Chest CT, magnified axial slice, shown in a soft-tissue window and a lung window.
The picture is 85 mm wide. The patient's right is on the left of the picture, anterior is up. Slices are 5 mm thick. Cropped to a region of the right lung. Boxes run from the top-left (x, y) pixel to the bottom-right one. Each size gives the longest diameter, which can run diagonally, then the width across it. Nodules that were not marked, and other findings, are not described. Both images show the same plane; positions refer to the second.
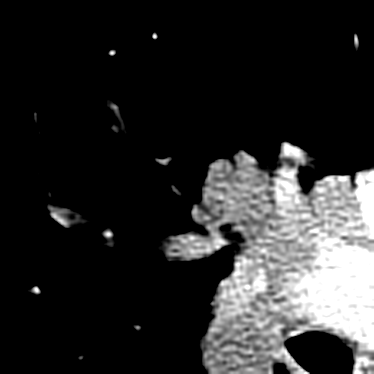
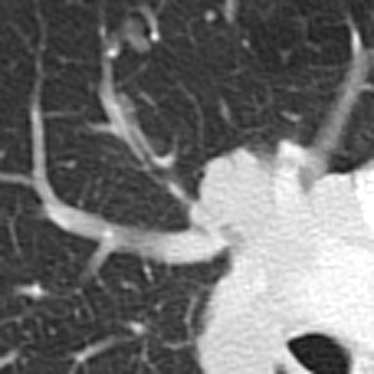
A solid nodule is seen in the right lung; it measures about 17 by 16 mm on this slice. It is of uniform soft-tissue density and hides the vessels within it. It is of soft-tissue attenuation, about 40 HU. Location on the image: (203, 154) to (271, 222).